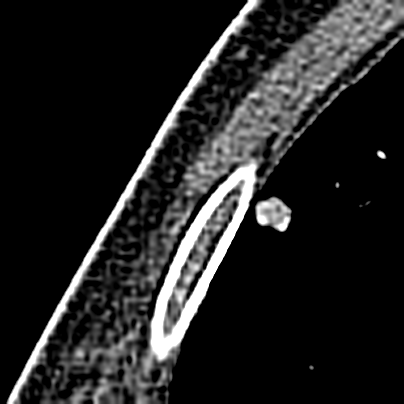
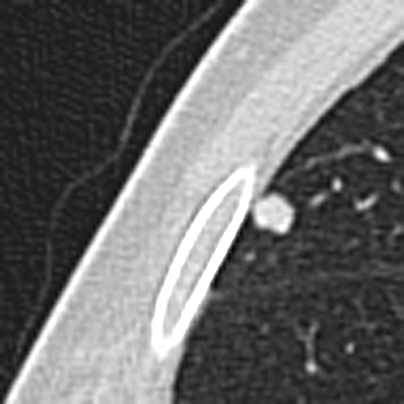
CT of the lungs, axial image, magnified, shown in a soft-tissue window and a lung window.
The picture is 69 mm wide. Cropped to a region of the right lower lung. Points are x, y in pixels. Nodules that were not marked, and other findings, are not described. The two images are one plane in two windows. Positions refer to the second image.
Solid nodule in the lower zone of the right lung, in contact with the chest wall pleura, about 7 mm. It is of uniform soft-tissue density and hides the vessels within it. Position: (274, 214).